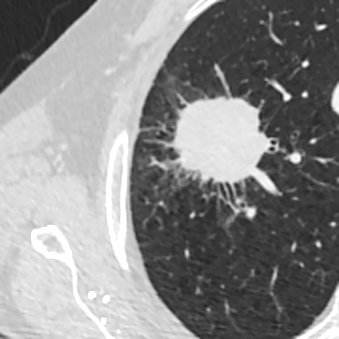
CT of the chest, enlarged transverse slice, lung window.
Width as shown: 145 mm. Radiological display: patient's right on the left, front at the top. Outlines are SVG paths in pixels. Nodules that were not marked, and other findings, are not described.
Findings: This slice shows a solid mass of about 42 x 37 mm in the lung, away from the chest wall. Its outline runs through M189 104L181 112L173 144L181 150L178 161L186 168L199 169L203 179L213 176L231 183L249 174L270 145L257 132V110L242 100L223 98Z.